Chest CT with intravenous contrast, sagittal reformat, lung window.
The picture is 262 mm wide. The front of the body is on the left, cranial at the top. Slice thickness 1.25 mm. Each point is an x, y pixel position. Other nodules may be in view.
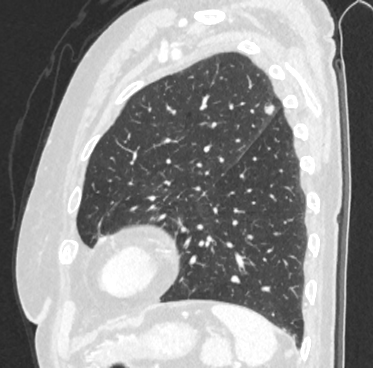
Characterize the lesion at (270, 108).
Solid nodule in the upper lung, posteriorly, about 0.7 x 0.5 cm.